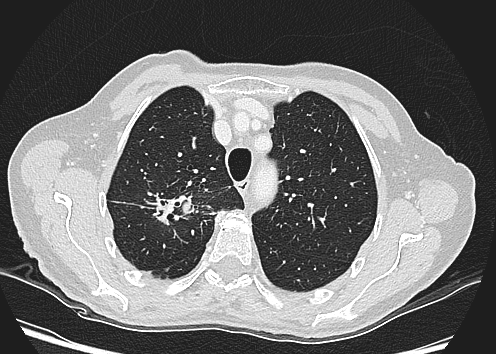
Chest CT, contrast-enhanced, transverse slice at the level of the upper lung zones, lung window settings.
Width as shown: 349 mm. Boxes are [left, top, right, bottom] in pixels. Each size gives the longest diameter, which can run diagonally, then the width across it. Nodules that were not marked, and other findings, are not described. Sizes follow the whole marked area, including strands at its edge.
This slice shows a solid lung mass of about 34 by 23 mm in the right upper lobe. It lies within [146, 193, 193, 224].